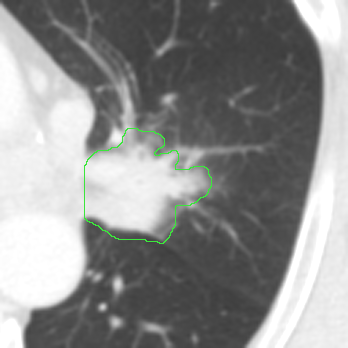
Thoracic CT, magnified axial slice, lung window.
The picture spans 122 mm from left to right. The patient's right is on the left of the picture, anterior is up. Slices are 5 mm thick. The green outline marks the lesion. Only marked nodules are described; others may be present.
FINDINGS: Solid mass in the lung, away from the chest wall, about 45 x 41 mm.
Impression: Solid mass in the lung, 45 mm.